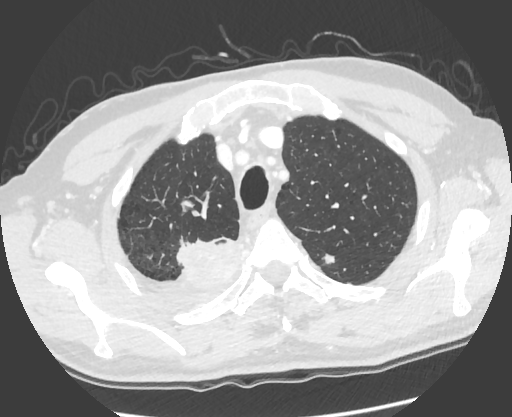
CT of the lungs with intravenous contrast, transverse slice, lung window (level -600, width 1600 HU).
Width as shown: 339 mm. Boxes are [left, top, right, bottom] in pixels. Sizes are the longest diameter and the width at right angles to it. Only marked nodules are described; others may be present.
At least three lesions are seen on this slice. (1) 0.8 x 0.8 cm irregular nodule or cluster of touching nodules in the upper zone of the right lung, within [182, 201, 192, 211]. (2) Solid mass, 4.8 x 3.3 cm, in the upper zone of the right lung, posteriorly, within [178, 241, 237, 288]. (3) Nodule, 0.7 x 0.6 cm, in the upper zone of the left lung, posteriorly, within [324, 255, 333, 263].